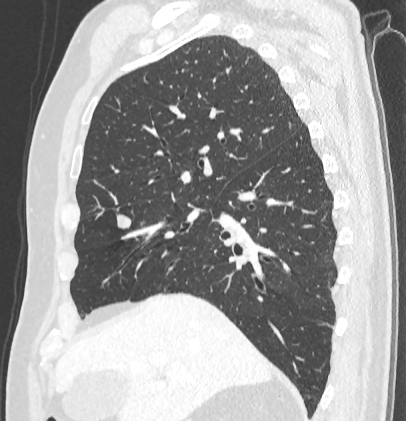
Thoracic CT, contrast-enhanced, sagittal reformatted image, lung window (level -600, width 1500 HU).
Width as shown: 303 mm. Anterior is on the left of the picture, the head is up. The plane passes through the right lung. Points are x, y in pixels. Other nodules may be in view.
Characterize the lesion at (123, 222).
Rounded solid nodule in the mid zone of the right lung, anterior, about 12 x 11 mm.